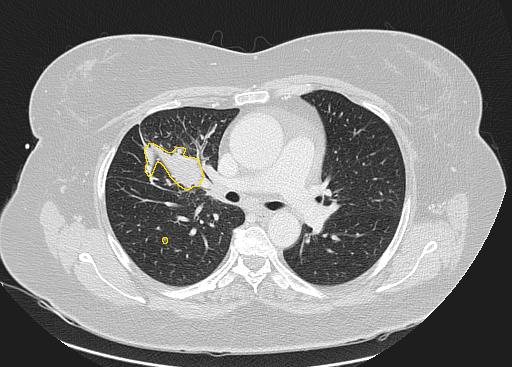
CT of the lungs, contrast-enhanced, axial slice, lung window (level -450, width 1500 HU).
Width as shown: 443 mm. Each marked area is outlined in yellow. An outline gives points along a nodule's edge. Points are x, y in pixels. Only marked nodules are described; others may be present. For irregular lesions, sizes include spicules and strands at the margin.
{"findings": "This slice shows at least two lesions. (1) Pulmonary nodule, 4 mm, in the right mid zone, posteriorly, at (165, 240). (2) Irregular mass or group of merging nodules, 56 x 36 mm, in the right lung, outline 145,149 148,161 146,171 149,175 158,160 183,187 198,185 202,177 196,159 182,155 184,149 177,148 167,153 152,144.", "impression": "Multiple pulmonary lesions in the right lung, up to 56 mm here."}